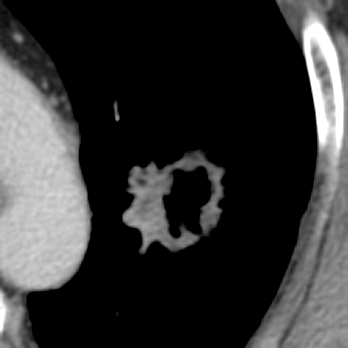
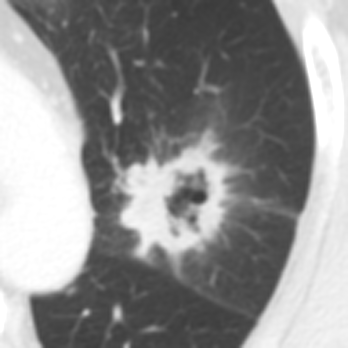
CT of the lungs, targeted axial image, shown in a soft-tissue window and a lung window.
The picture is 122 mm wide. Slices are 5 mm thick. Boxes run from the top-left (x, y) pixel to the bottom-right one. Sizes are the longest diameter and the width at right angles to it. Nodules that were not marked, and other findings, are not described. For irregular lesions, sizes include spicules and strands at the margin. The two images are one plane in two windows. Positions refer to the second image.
This slice shows an irregularly shaped solid mass of about 53 x 41 mm in the lung, surrounded by aerated lung. A small air space lies inside it, an air bronchogram or a cavity. Position: (119, 130) to (242, 277).